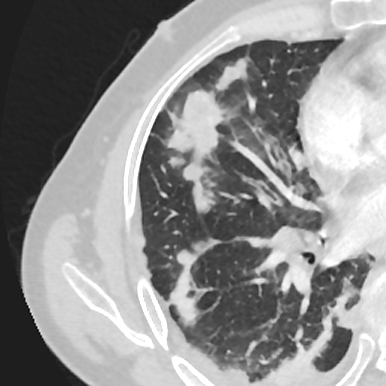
CT of the chest, seven magnified axial slices from top to bottom, lung window settings.
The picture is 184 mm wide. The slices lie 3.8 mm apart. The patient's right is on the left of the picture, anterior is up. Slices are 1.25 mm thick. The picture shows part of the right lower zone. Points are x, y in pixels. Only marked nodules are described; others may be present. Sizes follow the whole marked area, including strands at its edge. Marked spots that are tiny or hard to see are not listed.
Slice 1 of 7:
At least two lesions are seen on this slice. (1) 3.4 x 2.5 cm lesion in the right lower lung, at (201, 115). (2) Lesion, 2.0 x 1.0 cm, in the right lower zone, at (231, 74).
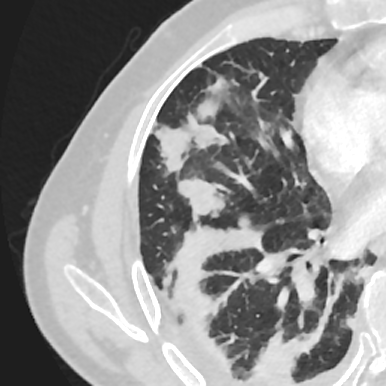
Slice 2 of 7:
At least three lesions are seen on this slice. (1) 3.0 x 2.7 cm irregular mass or group of merging nodules in the right lower lung, at (174, 144). (2) 2.4 x 1.7 cm lesion in the lower zone of the right lung, at (203, 197). (3) 2.4 x 1.1 cm irregular nodule or cluster of touching nodules in the lower zone of the right lung, at (210, 108).
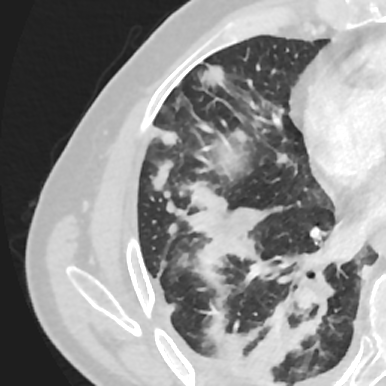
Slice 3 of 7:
At least two lesions are seen on this slice. (1) Irregular nodule or cluster of touching nodules, 2.8 x 1.3 cm, in the lower zone of the right lung, at (161, 178). (2) Group of merging nodules or irregular mass, 4.6 x 4.2 cm, in the lower zone of the right lung, at (229, 230).
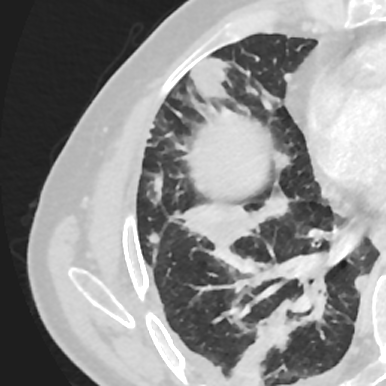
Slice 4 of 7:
Three lesions are seen on this slice. (1) Lung nodule, 0.6 x 0.6 cm, in the right lung, peripheral, at (154, 239). (2) Lesion, 2.3 x 2.1 cm, in the lower zone of the right lung, at (208, 76). (3) Lesion, 5.2 x 2.3 cm, in the lower zone of the right lung, at (223, 225).
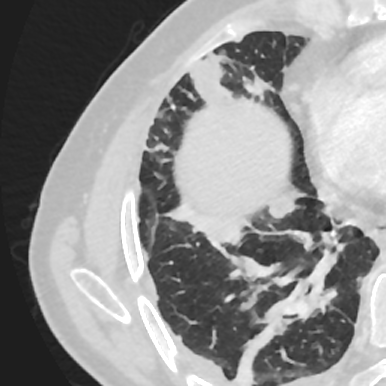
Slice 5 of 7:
This slice shows at least three lesions. (1) Irregular nodule or cluster of touching nodules, 2.8 x 2.5 cm, in the lower zone of the right lung, at (206, 74). (2) 4.0 x 1.9 cm group of merging nodules or irregular mass in the lower zone of the right lung, at (219, 230). (3) 1.9 x 1.5 cm lesion in the lower zone of the right lung, at (284, 204).
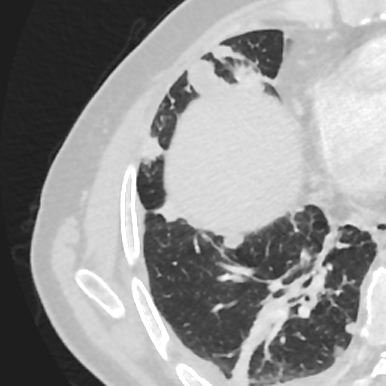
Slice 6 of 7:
There are five pulmonary nodules on this slice. (1) Solid lesion, 1.3 x 0.9 cm, in the right lung, at (155, 148). (2) Lesion, 2.2 x 1.6 cm, in the lower zone of the right lung, at (201, 75). (3) 1.9 x 1.0 cm lesion in the right lower lung, at (248, 77). (4) Lung nodule, 0.6 x 0.5 cm, in the right lung, at (339, 351). (5) 0.6 x 0.5 cm lung nodule in the right lung, at (351, 326).
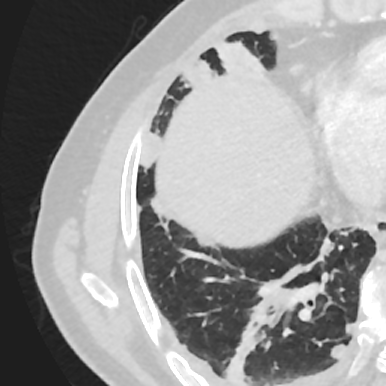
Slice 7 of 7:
There are five pulmonary nodules on this slice. (1) 1.8 x 1.1 cm solid lesion in the right lung, at (153, 145). (2) Lesion, 1.5 x 1.4 cm, in the lower zone of the right lung, at (198, 71). (3) Lesion, 2.8 x 1.6 cm, in the right lower zone, at (235, 57). (4) 0.7 x 0.4 cm lung nodule in the right lung, at (338, 352). (5) Lung nodule, 0.5 x 0.4 cm, in the right lung, at (350, 328).
IMPRESSION: These slices show multiple lesions in the right lung.